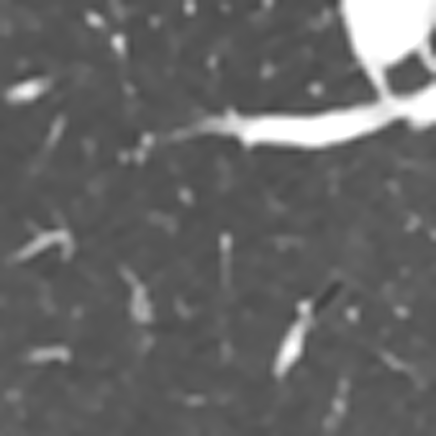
Thoracic CT, transverse slice, magnified, lung window settings.
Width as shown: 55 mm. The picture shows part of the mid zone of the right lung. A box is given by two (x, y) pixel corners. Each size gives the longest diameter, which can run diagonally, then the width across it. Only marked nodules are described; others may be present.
{"findings": "A nodule is seen in the right mid zone; it measures about 4 mm on this slice. It is larger on the slices below.", "position": "Its bounding box is (133, 293)-(153, 322)."}